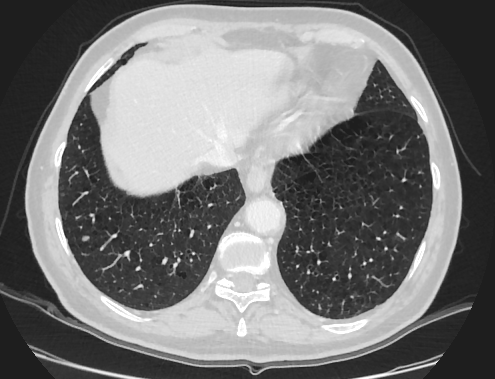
CT of the lungs with intravenous contrast, transverse slice, lung window.
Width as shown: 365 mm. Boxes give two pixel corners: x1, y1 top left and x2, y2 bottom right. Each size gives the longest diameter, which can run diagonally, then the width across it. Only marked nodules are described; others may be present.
Solid nodule in the right basal lung, posterior, about 0.7 x 0.4 cm. Location on the image: x1=81 y1=237 x2=90 y2=241.